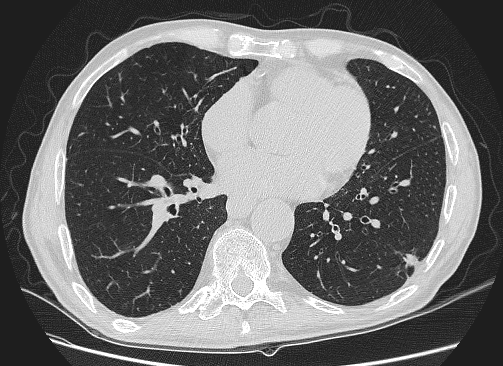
CT of the chest, an overview slice, then enlarged views.
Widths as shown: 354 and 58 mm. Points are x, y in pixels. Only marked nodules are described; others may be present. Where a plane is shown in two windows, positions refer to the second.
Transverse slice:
There is a solid nodule in the left lung, posterior, against the costal pleura, measuring about 12 x 9 mm. Location on the image: (411, 260).
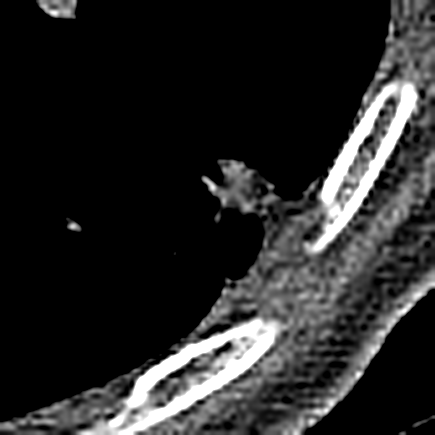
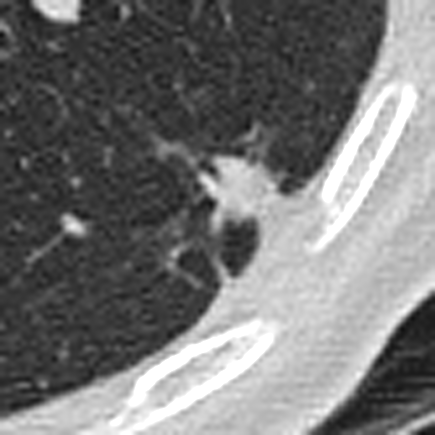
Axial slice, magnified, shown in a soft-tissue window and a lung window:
A solid nodule is seen in the lung, abutting the pleura; it measures about 12 x 9 mm on this slice.
Conclusion: Solid nodule in the left lung, up to 12 mm on these images.